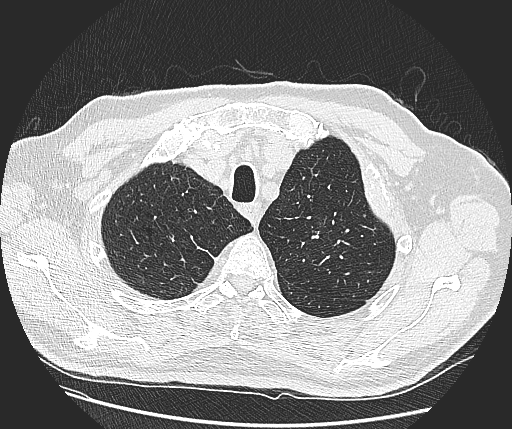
CT of the lungs, six axial slices from top to bottom, lung window.
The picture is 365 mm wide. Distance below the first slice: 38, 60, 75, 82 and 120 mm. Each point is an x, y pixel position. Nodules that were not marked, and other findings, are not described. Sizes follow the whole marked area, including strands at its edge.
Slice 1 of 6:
No nodule is marked on this slice.
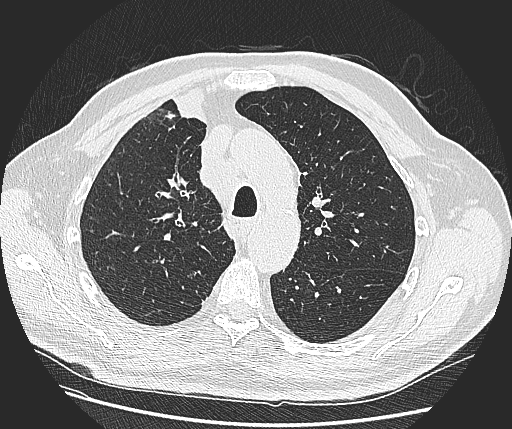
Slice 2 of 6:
Solid mass in the right lung, anteriorly, about 3.0 x 2.6 cm. It lies at (190, 104).
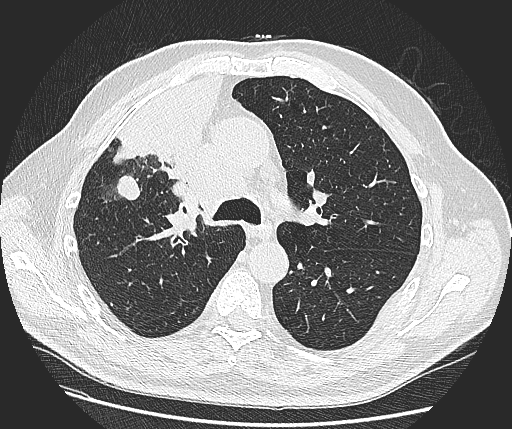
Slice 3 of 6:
The mass measures about 9.9 x 6.7 cm here. Location on the image: (171, 126).
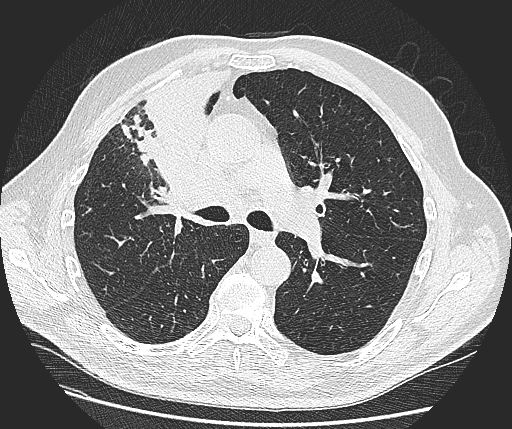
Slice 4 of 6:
The mass measures about 10.8 x 8.3 cm here. Location on the image: (177, 110).
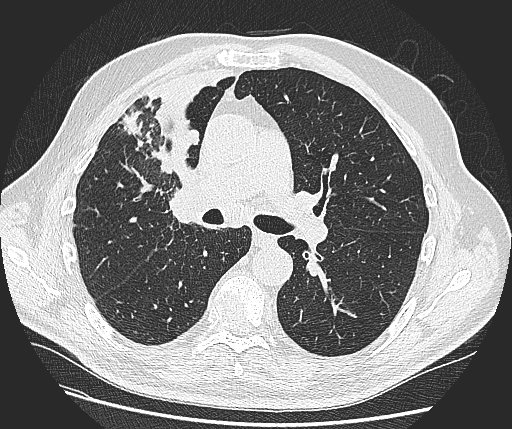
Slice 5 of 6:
The mass measures about 8.8 x 5.9 cm here. Position: (176, 95).
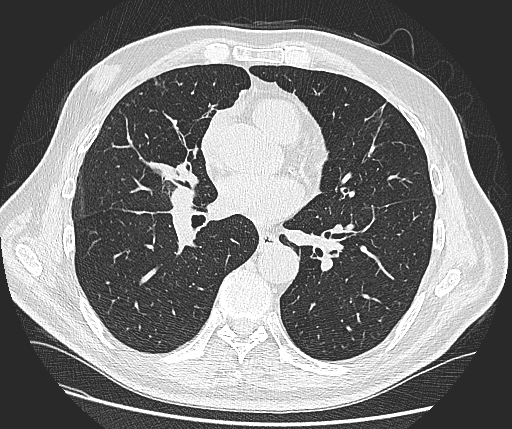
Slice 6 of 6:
No nodule is marked on this slice.
Summary: Solid mass in the right lung, up to 10.8 cm on these images.